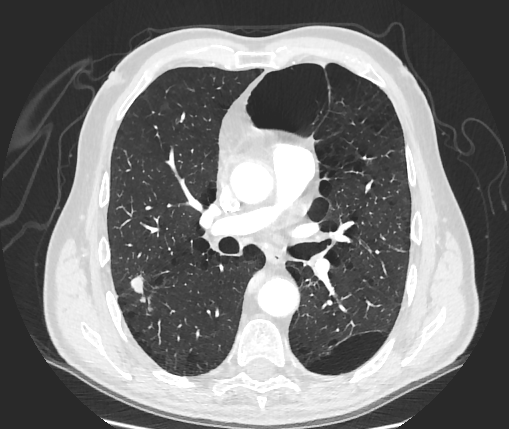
Thoracic CT with intravenous contrast, series of seven axial images, cranial to caudal, lung window (level -550, width 1400 HU).
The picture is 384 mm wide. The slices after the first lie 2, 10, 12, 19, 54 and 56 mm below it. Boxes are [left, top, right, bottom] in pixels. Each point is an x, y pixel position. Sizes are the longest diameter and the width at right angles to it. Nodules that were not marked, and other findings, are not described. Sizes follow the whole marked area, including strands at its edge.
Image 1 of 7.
Two nodules are seen on this slice. (1) Solid nodule, 15 x 10 mm, in the mid zone of the right lung, within [131, 275, 143, 294]. (2) Solid nodule, 5 mm, in the right mid lung, within [140, 297, 146, 303].
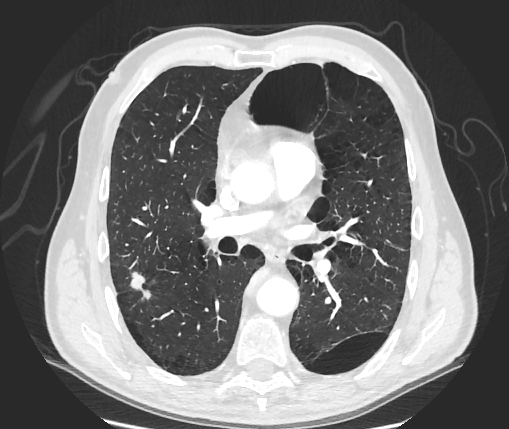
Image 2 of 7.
A cluster of touching nodules or irregular nodule is seen in the right mid lung; it measures about 25 x 12 mm on this slice. Position: [131, 272, 151, 300].
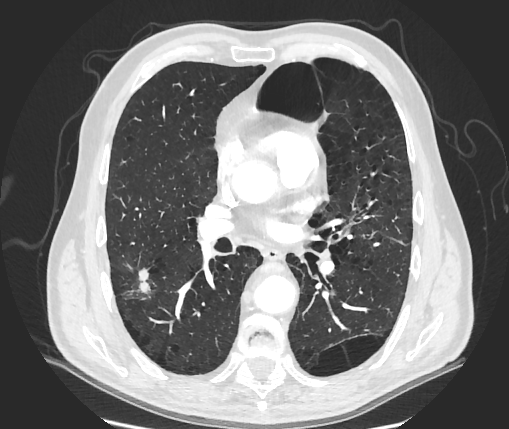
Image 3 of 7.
A cluster of touching nodules or irregular nodule is seen in the right mid zone; it measures about 20 x 10 mm on this slice. Location on the image: [139, 268, 150, 294].
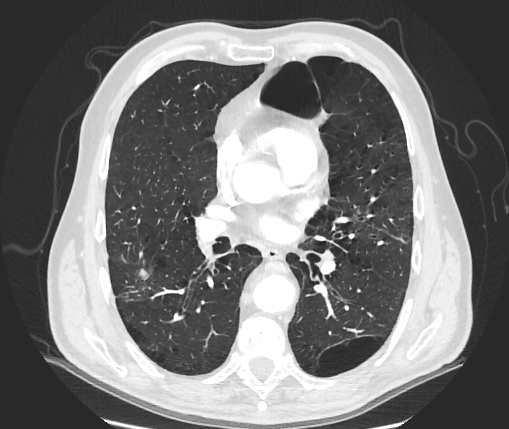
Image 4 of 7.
This slice shows two pulmonary nodules. (1) 6 x 4 mm nodule in the right mid lung, away from the chest wall, at (141, 254). (2) Solid nodule, 10 x 7 mm, in the right mid zone, within [140, 269, 148, 280].
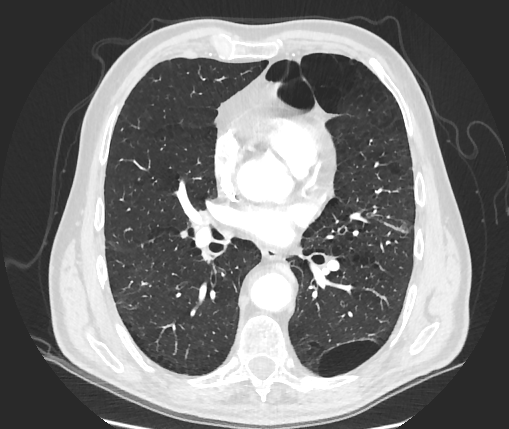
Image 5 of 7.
This slice shows a nodule of about 7 mm in the right mid lung. Its bounding box is [181, 230, 188, 238].
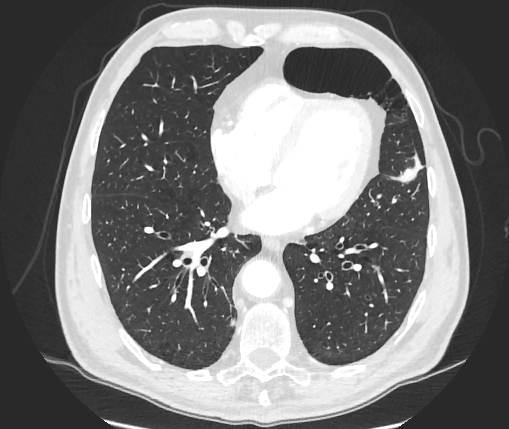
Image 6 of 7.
This slice shows a solid nodule of about 7 x 4 mm in the right lower lobe, posterior. Location on the image: (233, 322).
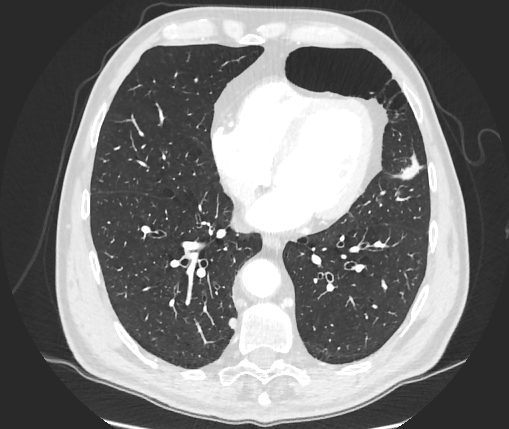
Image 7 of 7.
There is a solid nodule in the right lower lobe, posteriorly, measuring about 9 x 7 mm. It is of uniform soft-tissue density and hides the vessels within it. Position: [229, 318, 237, 329].
IMPRESSION: Multiple pulmonary nodules in the right lung.